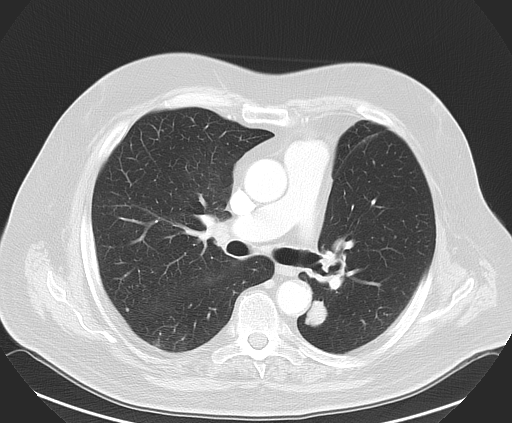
Thoracic CT with intravenous contrast, axial slice, lung window (level -550, width 1400 HU).
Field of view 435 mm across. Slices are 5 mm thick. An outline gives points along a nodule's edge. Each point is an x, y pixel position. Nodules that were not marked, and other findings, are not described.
{"findings": "There are two pulmonary nodules on this slice. (1) 4 mm nodule in the right mid zone, posterior, subpleural, at (127, 310). (2) 24 by 16 mm solid nodule in the mid zone of the left lung, posteriorly, outline (322, 302) (314, 302) (308, 310) (305, 319) (306, 325) (315, 326) (322, 322) (326, 317) (327, 313).", "impression": "Two pulmonary nodules, one in each lung, the largest 24 mm on this slice."}